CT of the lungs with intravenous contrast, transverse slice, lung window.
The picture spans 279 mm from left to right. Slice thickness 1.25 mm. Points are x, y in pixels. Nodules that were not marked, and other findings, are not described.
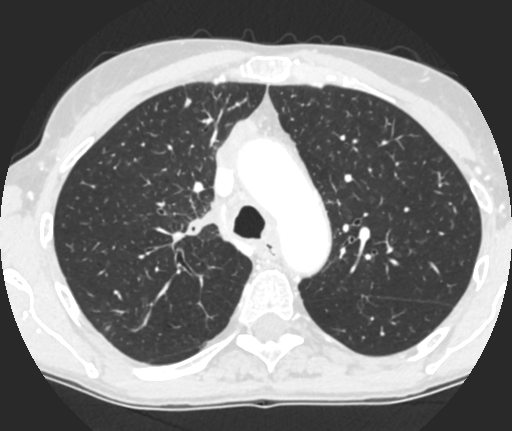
On this image: Pulmonary nodule in the right upper zone, anterior, about 3 mm. It lies at (188, 101).